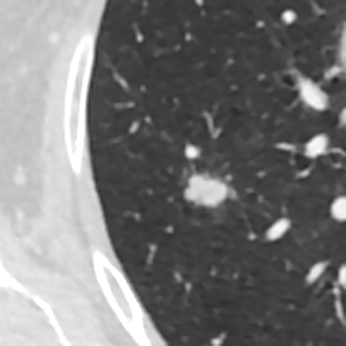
Thoracic CT, targeted axial slice, lung window settings.
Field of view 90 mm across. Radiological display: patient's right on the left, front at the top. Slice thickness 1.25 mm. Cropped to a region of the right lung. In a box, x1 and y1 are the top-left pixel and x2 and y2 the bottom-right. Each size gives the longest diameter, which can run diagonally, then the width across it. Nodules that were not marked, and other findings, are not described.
This slice shows a solid nodule of about 12 by 10 mm in the right lung. Location on the image: x1=186 y1=173 x2=230 y2=210.